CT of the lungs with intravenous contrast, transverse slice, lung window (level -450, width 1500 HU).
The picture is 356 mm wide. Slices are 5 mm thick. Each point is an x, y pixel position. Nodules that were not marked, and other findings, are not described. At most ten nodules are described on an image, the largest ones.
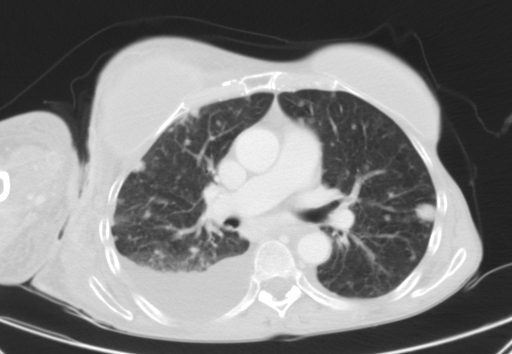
This slice shows many nodules. (1) Lesion, 12 by 7 mm, in the right lung, at (140, 167). (2) 8 by 6 mm nodule in the right mid lung, away from the chest wall, at (148, 214). (3) Irregular nodule or cluster of touching nodules, 13 by 4 mm, in the mid zone of the right lung, posterior, in contact with the chest wall pleura, at (161, 263). (4) Nodule, 9 by 5 mm, in the right mid zone, posterior, abutting the pleura, at (161, 254). (5) 6 by 4 mm nodule in the right mid lung, anteriorly, at (171, 129). (6) Irregular nodule or cluster of touching nodules, 13 by 8 mm, in the right mid lung, anterior, at (182, 121). (7) 7 by 5 mm nodule in the right mid zone, anterior, at (187, 143). (8) 8 mm nodule in the mid zone of the right lung, anterior, at (196, 114). (9) 7 by 5 mm nodule in the left mid zone, surrounded by aerated lung, at (387, 218). (10) 17 by 14 mm nodule in the mid zone of the left lung, abutting the pleura, at (426, 211).